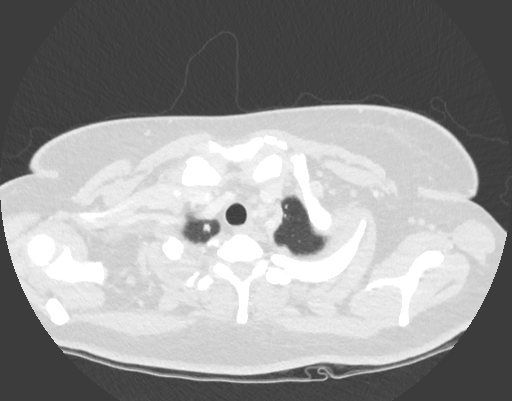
Thoracic CT with intravenous contrast, six axial slices from top to bottom, lung window settings.
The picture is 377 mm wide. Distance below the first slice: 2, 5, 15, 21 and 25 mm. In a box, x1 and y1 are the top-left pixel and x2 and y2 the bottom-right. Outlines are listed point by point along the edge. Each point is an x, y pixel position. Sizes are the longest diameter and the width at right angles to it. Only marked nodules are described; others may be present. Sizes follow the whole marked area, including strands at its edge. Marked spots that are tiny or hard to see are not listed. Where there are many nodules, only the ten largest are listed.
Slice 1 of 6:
This slice shows three pulmonary nodules. (1) 0.6 x 0.6 cm nodule in the right upper zone, subpleural, within x1=204 y1=225 x2=211 y2=233. (2) Nodule, 0.3 x 0.2 cm, in the upper zone of the left lung, abutting the mediastinal or hilar structures, at (285, 217). (3) Nodule, 0.4 x 0.3 cm, in the left upper lung, close to the pleura, at (287, 205).
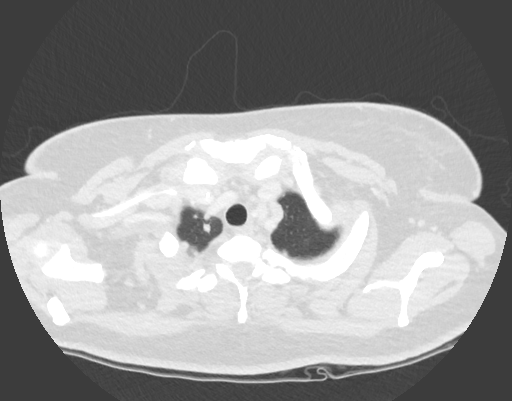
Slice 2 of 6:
This slice shows four pulmonary nodules. (1) 0.4 x 0.3 cm nodule in the right upper zone, subpleural, at (194, 216). (2) 0.5 x 0.4 cm nodule in the right upper lung, against the mediastinum or hilum, within x1=204 y1=215 x2=210 y2=219. (3) 0.8 x 0.5 cm nodule in the upper zone of the right lung, close to the pleura, within x1=203 y1=223 x2=210 y2=233. (4) 0.5 x 0.4 cm nodule in the upper zone of the left lung, posterior, within x1=282 y1=249 x2=288 y2=255.
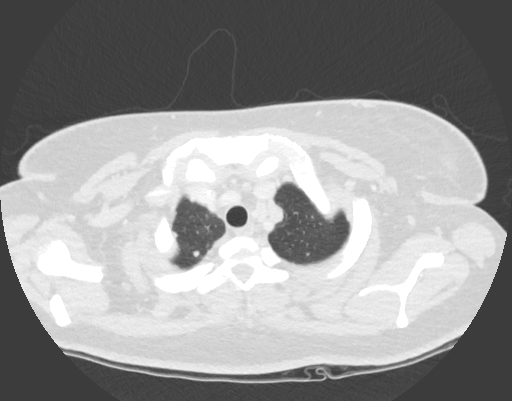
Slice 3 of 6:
Six nodules are seen on this slice. (1) Nodule, 0.5 x 0.3 cm, in the upper zone of the right lung, within x1=172 y1=232 x2=178 y2=237. (2) 0.6 x 0.5 cm nodule in the right upper lung, posteriorly, subpleural, within x1=192 y1=251 x2=200 y2=257. (3) 0.4 x 0.3 cm nodule in the left upper zone, at (295, 213). (4) 0.4 x 0.3 cm nodule in the left upper zone, posteriorly, close to the pleura, at (307, 254). (5) Nodule, 0.4 x 0.3 cm, in the left upper zone, subpleural, at (312, 217). (6) Nodule, 0.3 x 0.2 cm, in the upper zone of the left lung, at (320, 224).
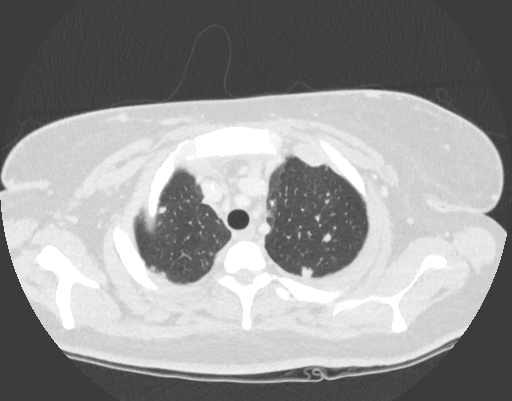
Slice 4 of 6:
At least eight nodules are seen on this slice. (1) 1.6 x 0.5 cm cluster of touching nodules or irregular nodule in the right upper zone, posterior, abutting the pleura, within x1=149 y1=265 x2=167 y2=276. (2) Nodule, 0.7 x 0.5 cm, in the upper zone of the right lung, against the mediastinum or hilum, within x1=159 y1=207 x2=167 y2=213. (3) Nodule, 0.7 x 0.6 cm, in the upper zone of the left lung, within x1=266 y1=211 x2=272 y2=219. (4) Nodule, 0.6 x 0.5 cm, in the left upper zone, within x1=269 y1=200 x2=275 y2=207. (5) Nodule, 1.1 x 1.0 cm, in the upper zone of the left lung, posteriorly, abutting the pleura, within x1=300 y1=267 x2=313 y2=278. (6) Nodule, 0.5 x 0.4 cm, in the left upper lung, at (316, 218). (7) Nodule, 0.4 x 0.4 cm, in the upper zone of the left lung, at (327, 201). (8) 0.8 x 0.6 cm nodule in the left upper lung, away from the chest wall, within x1=323 y1=232 x2=331 y2=241.
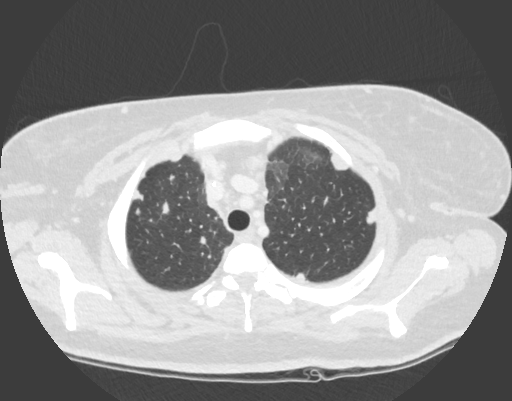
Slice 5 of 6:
At least nine nodules are seen on this slice. (1) 0.9 x 0.9 cm cluster of touching nodules or irregular nodule in the upper zone of the right lung, within x1=132 y1=190 x2=143 y2=200. (2) Nodule, 0.6 x 0.4 cm, in the right upper lung, at (138, 212). (3) Nodule, 1.0 x 0.6 cm, in the upper zone of the right lung, within x1=162 y1=201 x2=168 y2=214. (4) 0.6 x 0.4 cm nodule in the upper zone of the right lung, anteriorly, at (172, 177). (5) 0.6 x 0.6 cm nodule in the right upper zone, away from the chest wall, within x1=200 y1=237 x2=206 y2=244. (6) 0.4 x 0.3 cm nodule in the right upper lung, posteriorly, at (210, 256). (7) Nodule, 0.9 x 0.6 cm, in the left upper lung, posteriorly, within x1=295 y1=273 x2=306 y2=280. (8) Nodule, 1.8 x 0.9 cm, in the left upper lung, anteriorly, within x1=330 y1=153 x2=347 y2=172. (9) 1.3 x 0.7 cm nodule in the left upper zone, within x1=367 y1=209 x2=374 y2=226.
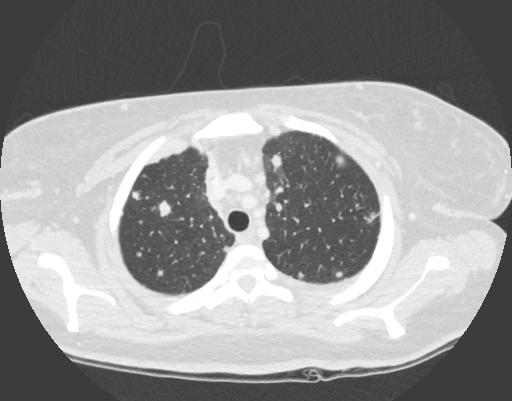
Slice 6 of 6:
Numerous pulmonary nodules are seen on this slice. (1) Nodule, 0.8 x 0.7 cm, in the upper zone of the right lung, abutting the pleura, within x1=132 y1=190 x2=141 y2=200. (2) Nodule, 0.5 x 0.5 cm, in the right upper zone, posterior, within x1=157 y1=270 x2=163 y2=275. (3) Nodule, 1.4 x 1.0 cm, in the right upper zone, away from the chest wall, within x1=158 y1=199 x2=170 y2=217. (4) 1.3 x 0.9 cm nodule in the left upper lung, anterior, within x1=271 y1=154 x2=282 y2=171. (5) Nodule, 1.0 x 0.5 cm, in the left upper lung, within x1=274 y1=202 x2=282 y2=214. (6) 0.8 x 0.6 cm nodule in the left upper lung, within x1=274 y1=187 x2=284 y2=197. (7) 0.5 x 0.4 cm nodule in the left upper lung, posterior, within x1=297 y1=272 x2=304 y2=278. (8) 0.7 x 0.6 cm nodule in the upper zone of the left lung, anteriorly, within x1=336 y1=157 x2=343 y2=166. (9) 0.6 x 0.5 cm nodule in the left upper zone, posteriorly, within x1=336 y1=271 x2=343 y2=277. (10) 1.2 x 0.6 cm cluster of touching nodules or irregular nodule in the left upper zone, outline 379,213 376,214 371,213 369,217 365,217 368,221 368,225.
Conclusion: Multiple pulmonary nodules in both lungs.